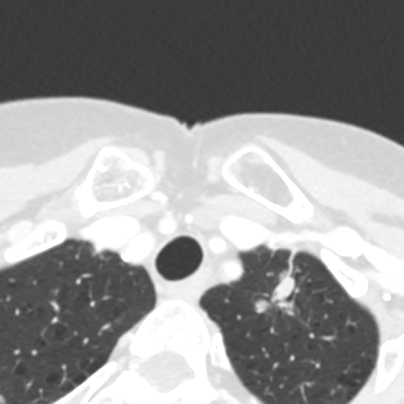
CT of the chest, series of six enlarged axial images, cranial to caudal, lung window settings.
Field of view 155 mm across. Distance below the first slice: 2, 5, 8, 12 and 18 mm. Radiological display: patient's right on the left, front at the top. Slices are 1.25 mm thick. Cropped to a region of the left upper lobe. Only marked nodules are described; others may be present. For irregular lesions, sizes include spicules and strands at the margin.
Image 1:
This slice shows a solid nodule of about 1.1 x 0.7 cm in the left upper lobe.
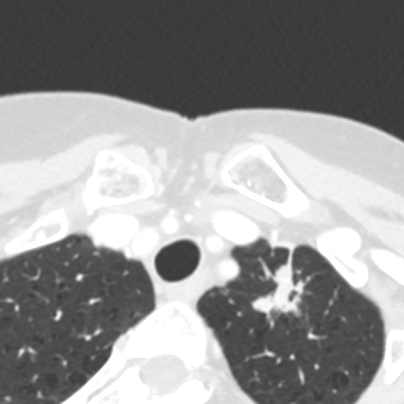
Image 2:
This slice shows a solid nodule of about 2.3 x 1.6 cm in the left upper lobe.
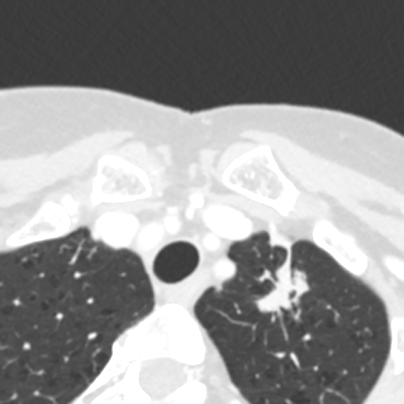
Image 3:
Solid nodule in the left upper lobe, about 2.2 x 1.6 cm.
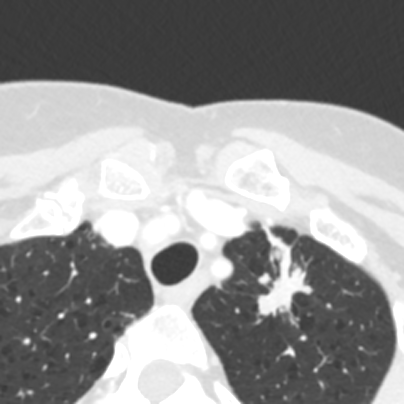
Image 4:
This slice shows an irregularly shaped solid mass of about 3.3 x 2.0 cm in the left upper lobe.
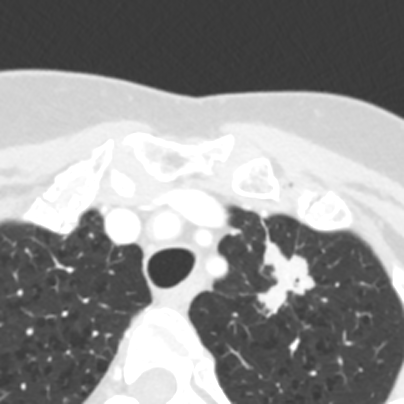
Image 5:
A solid nodule is seen in the left upper lobe; it measures about 3.0 x 2.2 cm on this slice. It is dense throughout, with no ground-glass part.
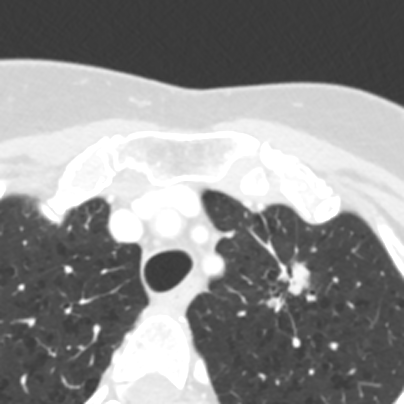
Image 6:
A solid nodule is seen in the left upper lobe; it measures about 1.3 x 0.8 cm on this slice.
IMPRESSION: Solid mass in the left upper lobe, up to 3.3 cm on these images.